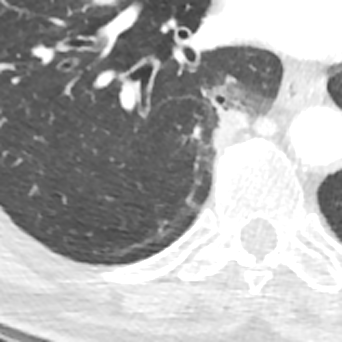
Thoracic CT, series of seven magnified axial images, cranial to caudal, lung window.
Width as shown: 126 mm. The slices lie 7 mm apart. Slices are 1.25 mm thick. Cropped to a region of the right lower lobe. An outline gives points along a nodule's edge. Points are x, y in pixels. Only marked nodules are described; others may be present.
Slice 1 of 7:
This slice shows a solid lung mass of about 17 x 12 mm in the right lower lobe. It is larger on the slices below. Outline: (243, 114) (221, 111) (221, 121) (214, 136) (214, 147) (218, 153) (248, 128) (249, 122).
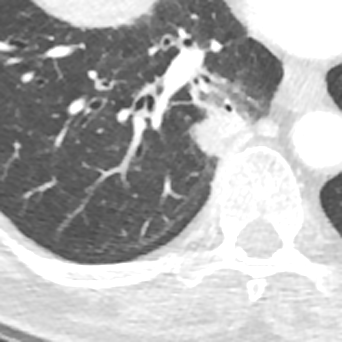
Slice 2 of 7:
It measures about 20 x 20 mm on this slice. It is larger on the slices below. Its outline runs through (203, 104) (210, 114) (210, 119) (195, 127) (197, 140) (203, 150) (212, 155) (222, 155) (235, 136) (248, 128) (248, 123) (244, 117) (235, 112) (219, 110).
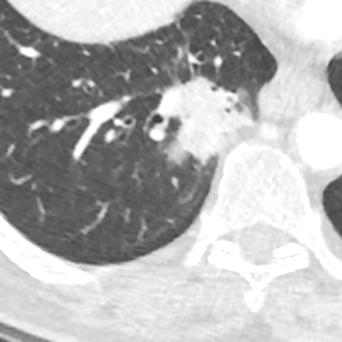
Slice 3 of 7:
At this level it is about 31 x 28 mm. It is larger on the slices below. Its outline runs through (202, 79) (182, 90) (175, 114) (188, 117) (180, 135) (182, 147) (205, 162) (232, 148) (239, 132) (252, 122) (243, 113) (227, 113) (233, 95) (216, 91).
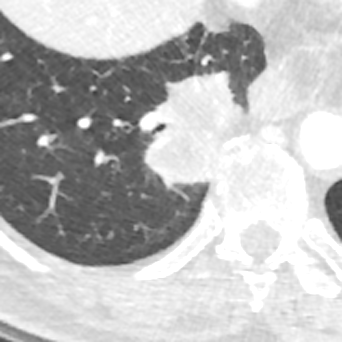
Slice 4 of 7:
At this level it is about 46 x 29 mm. It is of uniform soft-tissue density and hides the vessels within it. Its edge follows (226, 75) (192, 78) (171, 86) (160, 112) (165, 133) (147, 156) (169, 184) (194, 183) (213, 175) (218, 148) (235, 132) (241, 120) (241, 111) (231, 100).
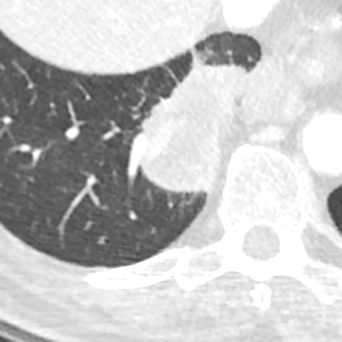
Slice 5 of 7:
About 53 x 36 mm here. Its outline runs through (240, 67) (197, 67) (164, 106) (145, 116) (145, 166) (155, 181) (184, 190) (205, 192) (211, 188) (218, 144) (235, 116) (246, 79) (246, 71).
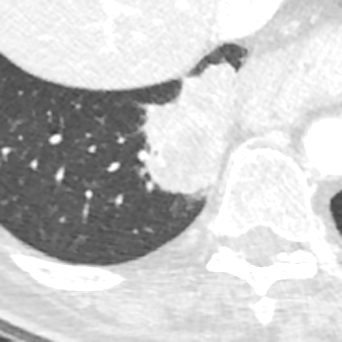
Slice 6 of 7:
It measures about 53 x 35 mm on this slice. Outline: (229, 65) (205, 69) (184, 82) (182, 93) (175, 102) (151, 106) (147, 129) (151, 145) (149, 174) (156, 188) (196, 192) (220, 177) (229, 116) (237, 93) (237, 75).
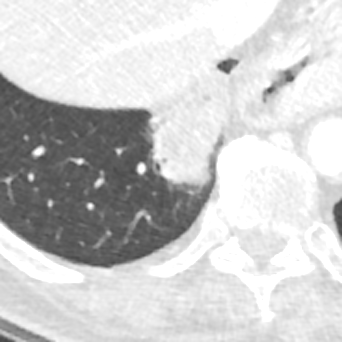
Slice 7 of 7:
The lung mass measures about 44 x 28 mm here. Its edge follows (226, 75) (219, 72) (208, 75) (162, 110) (156, 125) (156, 143) (160, 166) (167, 177) (185, 183) (207, 181) (209, 159) (233, 110) (233, 95).
IMPRESSION: Solid lung mass in the right lower lobe, up to 53 mm on these images. A lung mass over 3 cm is treated as cancer until proven otherwise and usually needs PET/CT and tissue sampling.